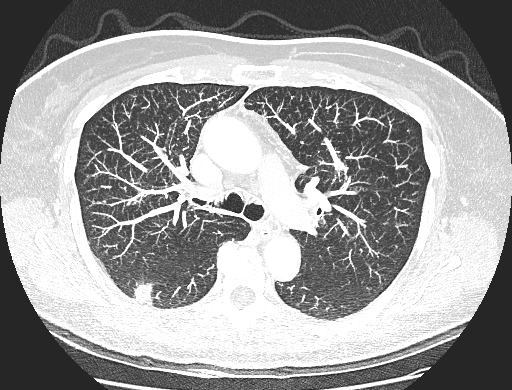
CT of the chest, axial MIP over 9 mm, lung window.
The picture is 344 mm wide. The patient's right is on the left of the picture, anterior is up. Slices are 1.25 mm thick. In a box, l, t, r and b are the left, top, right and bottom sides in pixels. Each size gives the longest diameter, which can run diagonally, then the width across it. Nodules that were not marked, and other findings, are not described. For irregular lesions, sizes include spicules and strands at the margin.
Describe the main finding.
There is a solid nodule in the right lung, posteriorly, measuring about 20 x 18 mm.
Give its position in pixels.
Location on the image: l=134, t=282, r=157, b=304.